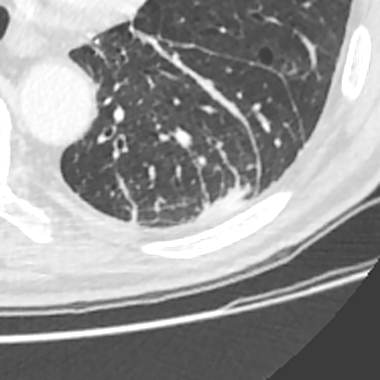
Thoracic CT, axial slice, magnified, lung window.
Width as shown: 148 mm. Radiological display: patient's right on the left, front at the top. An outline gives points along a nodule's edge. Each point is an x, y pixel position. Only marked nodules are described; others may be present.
Findings: Solid lesion in the lung, about 22 by 8 mm. Outline: (245, 192) (237, 188) (222, 201) (214, 203) (207, 209) (198, 222) (204, 224) (239, 210) (245, 203) (242, 199).